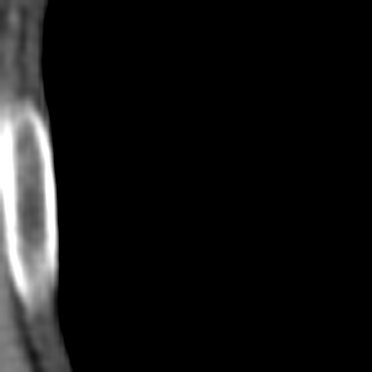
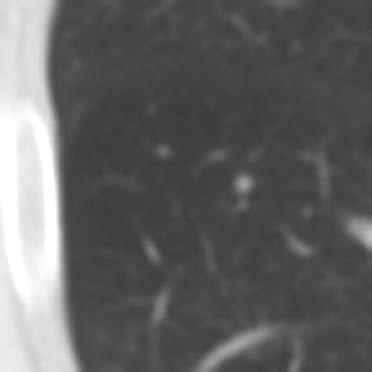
CT of the lungs, transverse slice, magnified, mediastinal window, then lung window.
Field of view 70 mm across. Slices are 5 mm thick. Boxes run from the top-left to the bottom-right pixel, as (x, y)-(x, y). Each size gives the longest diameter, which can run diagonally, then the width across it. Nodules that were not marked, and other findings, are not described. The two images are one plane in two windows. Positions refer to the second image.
Findings: Nodule in the lung, surrounded by aerated lung, about 5 mm. It lies within (233, 176)-(257, 195).
Impression: Nodule in the lung, 5 mm.